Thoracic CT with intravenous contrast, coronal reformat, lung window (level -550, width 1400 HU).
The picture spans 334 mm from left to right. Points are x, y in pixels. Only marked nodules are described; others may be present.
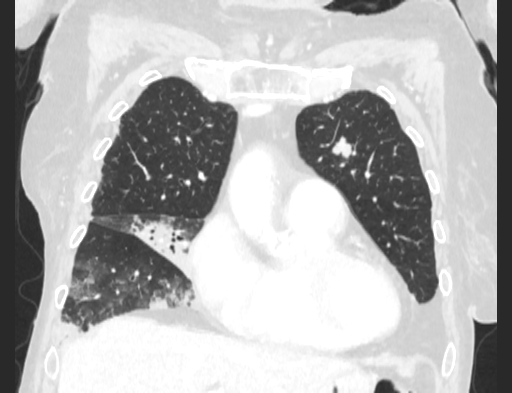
On this image: There is an irregular solid nodule in the left upper lobe, measuring about 13 by 11 mm. It is dense throughout, with no ground-glass part. Location on the image: (342, 146).
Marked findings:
13 mm solid nodule in the left upper lobe.